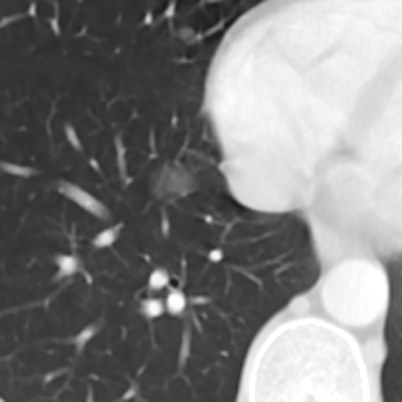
Thoracic CT, series of four magnified axial images, cranial to caudal, lung window settings.
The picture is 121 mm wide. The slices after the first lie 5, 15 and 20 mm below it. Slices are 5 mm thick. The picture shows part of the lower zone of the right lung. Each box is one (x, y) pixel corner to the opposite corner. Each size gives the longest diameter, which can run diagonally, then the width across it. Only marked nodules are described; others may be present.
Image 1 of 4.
This slice shows two pulmonary nodules. (1) 13 by 11 mm solid lung nodule in the lower zone of the right lung, within (152, 162) to (195, 198). (2) 5 mm lung nodule in the right lung, within (180, 25) to (193, 40).
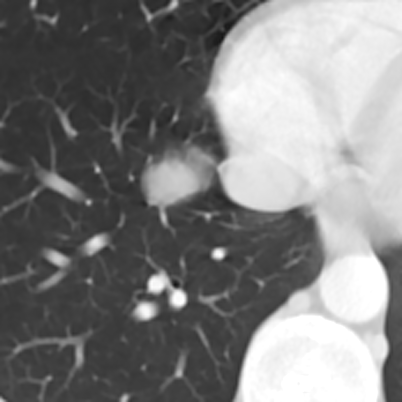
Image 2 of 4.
Solid lung nodule in the right lower lung, about 23 by 15 mm. Its bounding box is (139, 155) to (209, 207).
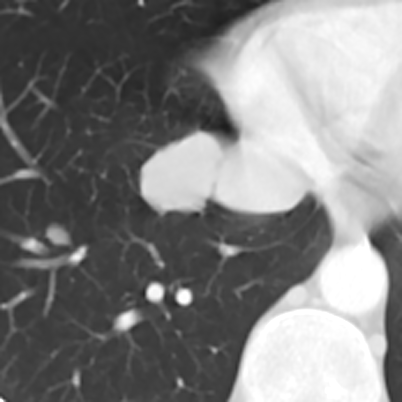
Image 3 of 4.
There are two pulmonary lesions on this slice. (1) Lung nodule, 8 by 5 mm, in the right lung, surrounded by aerated lung, within (46, 224) to (68, 246). (2) 30 by 23 mm solid mass in the right lower zone, within (139, 132) to (223, 216).
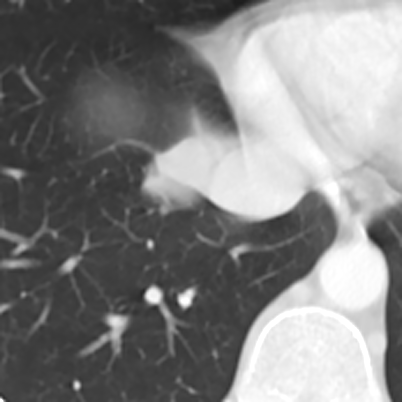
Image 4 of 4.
This slice shows an oval solid lung nodule of about 28 by 19 mm in the right lower zone. Position: (143, 136) to (225, 214).
IMPRESSION: Multiple pulmonary lesions in the right lung.